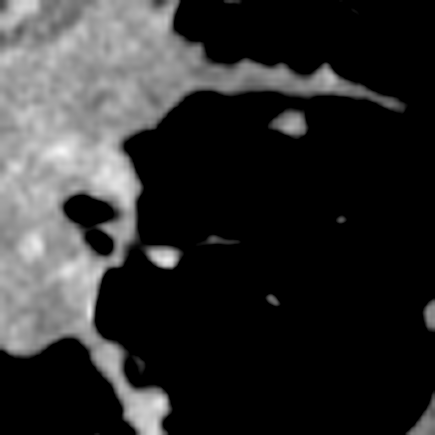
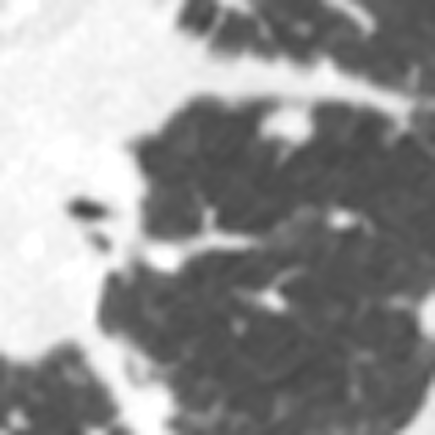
CT of the chest, targeted axial slice, mediastinal window, then lung window.
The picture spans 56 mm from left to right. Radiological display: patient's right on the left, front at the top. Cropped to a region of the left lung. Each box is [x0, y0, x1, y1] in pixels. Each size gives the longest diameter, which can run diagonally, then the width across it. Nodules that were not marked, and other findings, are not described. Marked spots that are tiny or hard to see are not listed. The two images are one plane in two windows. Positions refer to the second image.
Findings: There is a solid nodule in the left lung, measuring about 8 by 6 mm. Its bounding box is [259, 105, 324, 153].
Conclusion: Solid nodule in the left lung, 7 mm in average diameter.